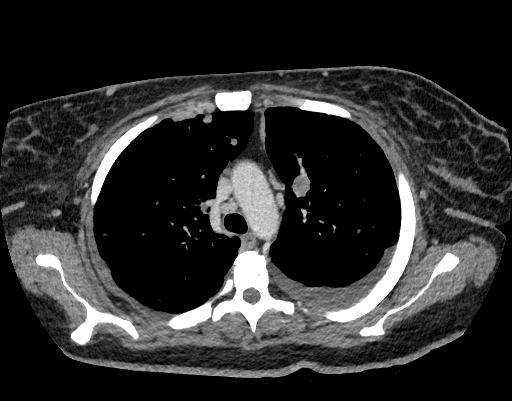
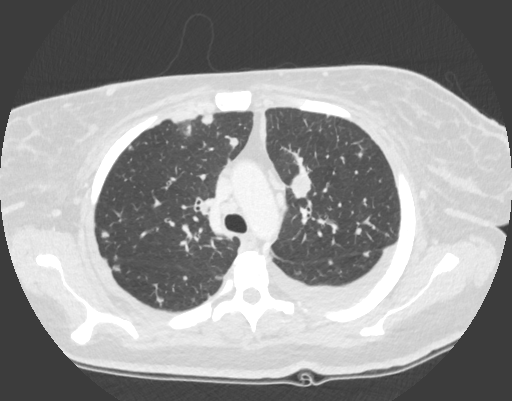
Chest CT, axial slice, shown in a soft-tissue window and a lung window.
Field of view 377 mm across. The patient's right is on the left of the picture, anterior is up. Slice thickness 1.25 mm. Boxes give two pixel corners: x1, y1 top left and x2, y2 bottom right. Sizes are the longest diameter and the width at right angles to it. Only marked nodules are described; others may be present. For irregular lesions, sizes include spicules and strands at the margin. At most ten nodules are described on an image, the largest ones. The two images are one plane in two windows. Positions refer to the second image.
Description: This slice shows many lesions. (1) 7 mm pulmonary nodule in the right lung, within x1=102 y1=231 x2=110 y2=238. (2) Pulmonary nodule, 10 by 6 mm, in the right upper zone, posteriorly, within x1=112 y1=265 x2=123 y2=274. (3) Pulmonary nodule, 9 by 4 mm, in the upper zone of the right lung, posterior, subpleural, within x1=154 y1=298 x2=165 y2=303. (4) 6 mm pulmonary nodule in the right upper zone, posteriorly, away from the chest wall, within x1=182 y1=274 x2=188 y2=281. (5) Solid pulmonary nodule, 9 by 6 mm, in the right upper lobe, anterior, abutting the pleura, within x1=184 y1=124 x2=192 y2=136. (6) Elongated opacity, 33 by 9 mm, in the right upper lobe, anteriorly, against the costal pleura, within x1=170 y1=114 x2=214 y2=125. (7) Pulmonary nodule, 8 by 6 mm, in the upper zone of the right lung, anteriorly, within x1=231 y1=137 x2=238 y2=147. (8) 32 by 17 mm group of merging nodules or irregular mass in the left upper lobe, within x1=289 y1=156 x2=312 y2=198. (9) 7 by 5 mm pulmonary nodule in the left upper lung, away from the chest wall, within x1=355 y1=228 x2=362 y2=235. (10) 6 mm pulmonary nodule in the left upper zone, posteriorly, within x1=362 y1=251 x2=369 y2=258.
Impression: Multiple pulmonary lesions in both lungs, up to 33 mm here.